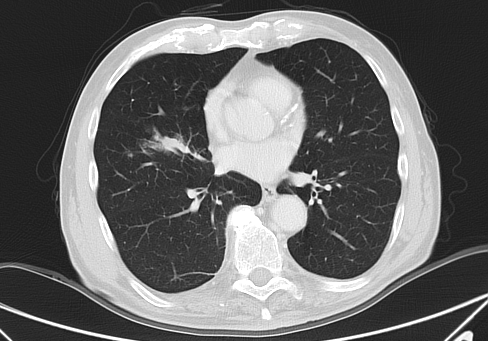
Chest CT with intravenous contrast, axial image, lung window.
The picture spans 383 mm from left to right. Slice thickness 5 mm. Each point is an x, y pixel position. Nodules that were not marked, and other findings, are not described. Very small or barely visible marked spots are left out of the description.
FINDINGS: Nodule in the right lung, about 2.6 x 1.4 cm. It lies at (162, 142).